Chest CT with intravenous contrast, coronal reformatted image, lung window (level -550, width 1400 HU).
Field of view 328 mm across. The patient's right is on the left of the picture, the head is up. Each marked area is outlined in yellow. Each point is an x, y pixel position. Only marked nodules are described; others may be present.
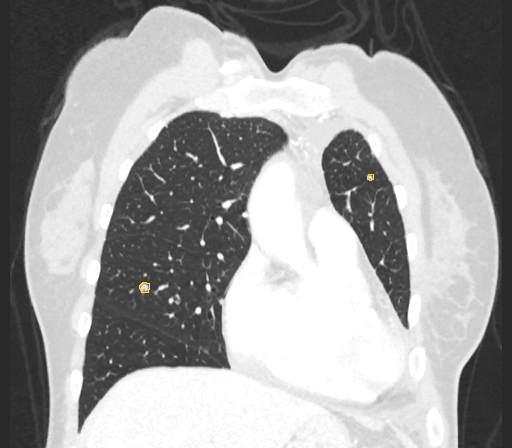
There are two pulmonary nodules on this plane. (1) Solid nodule, 6 mm, in the right lung, at (144, 287). (2) 3 mm nodule in the left lung, at (370, 177).